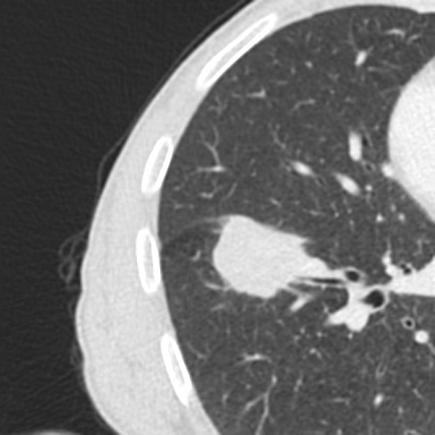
CT of the chest, targeted axial image, lung window settings.
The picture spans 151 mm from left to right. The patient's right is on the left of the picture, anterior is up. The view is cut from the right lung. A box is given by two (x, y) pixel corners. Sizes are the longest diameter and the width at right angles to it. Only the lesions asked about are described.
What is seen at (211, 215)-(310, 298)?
Solid mass in the right lung, away from the chest wall, about 36 by 32 mm.